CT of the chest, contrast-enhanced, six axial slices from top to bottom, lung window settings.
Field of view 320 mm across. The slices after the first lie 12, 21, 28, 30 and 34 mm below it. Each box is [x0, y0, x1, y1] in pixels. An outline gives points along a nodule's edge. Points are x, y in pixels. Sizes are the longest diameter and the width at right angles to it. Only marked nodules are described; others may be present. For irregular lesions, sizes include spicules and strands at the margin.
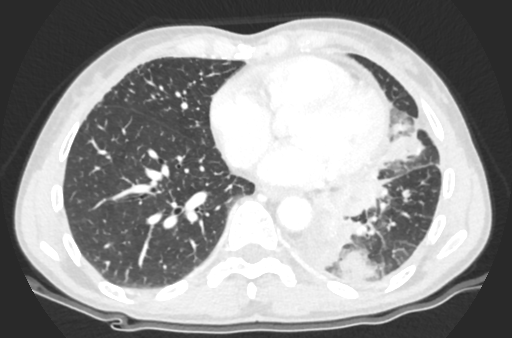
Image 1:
At least three lesions are seen on this slice. (1) 11.3 x 4.2 cm group of merging nodules or irregular mass in the left lung, posteriorly, within [298, 117, 425, 269]. (2) 2.6 x 2.2 cm solid lung nodule in the left lung, posterior, outline 351,251 339,261 338,265 341,270 340,278 350,282 366,284 368,283 369,279 377,276 376,266 367,263 367,257 365,255 361,255 361,250. (3) 0.8 x 0.6 cm lung nodule in the left lower lung, surrounded by aerated lung, within [402, 189, 410, 200].
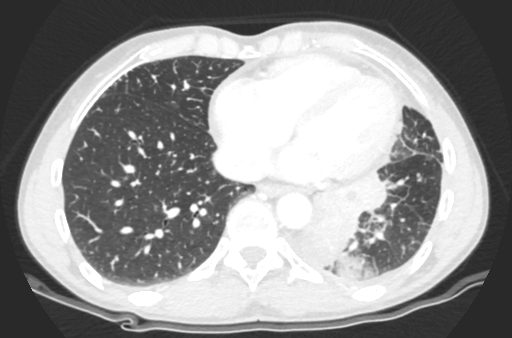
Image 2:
A group of merging nodules or irregular mass is seen in the left lung, posteriorly; it measures about 10.4 x 5.7 cm on this slice. Position: [292, 122, 402, 279].
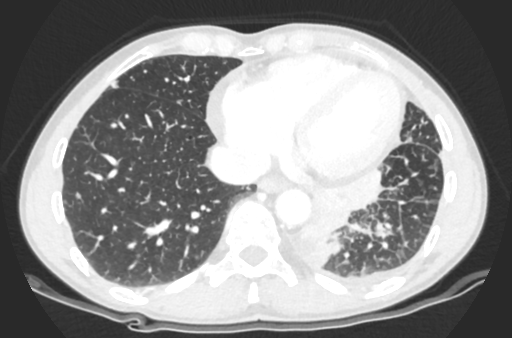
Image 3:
Group of merging nodules or irregular mass in the left lung, posterior, about 7.3 x 3.5 cm. Its edge follows 376,168 348,184 318,192 309,220 292,237 297,249 313,266 321,268 331,255 340,250 339,231 346,226 353,214 378,202 384,188 381,172.
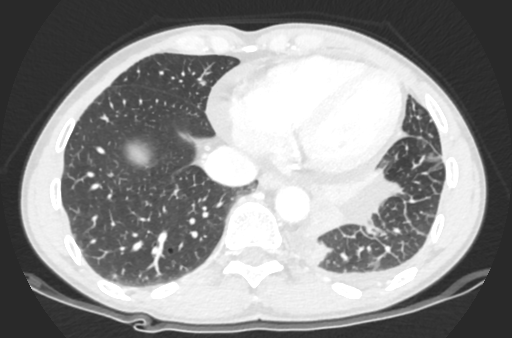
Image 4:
There is a lung nodule in the right basal lung, anterior, measuring about 0.4 x 0.3 cm. It lies within [199, 81, 205, 85].
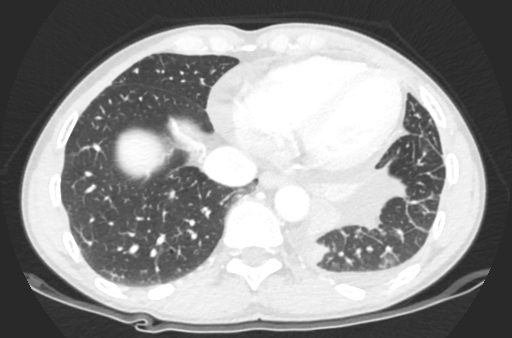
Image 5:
There is a lung nodule in the right basal zone, anteriorly, close to the pleura, measuring about 0.4 x 0.3 cm. Position: (136, 71).
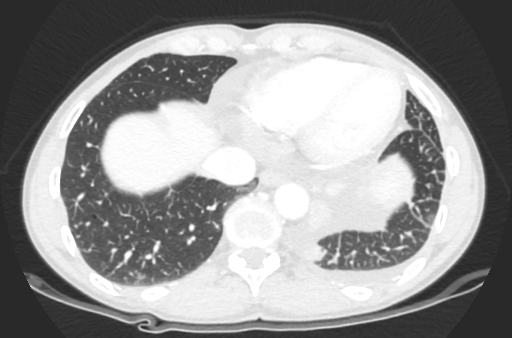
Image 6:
A lung nodule is seen in the basal zone of the right lung, posteriorly; it measures about 0.4 x 0.3 cm on this slice. Location on the image: (217, 227).
Conclusion: These slices show multiple lesions in both lungs.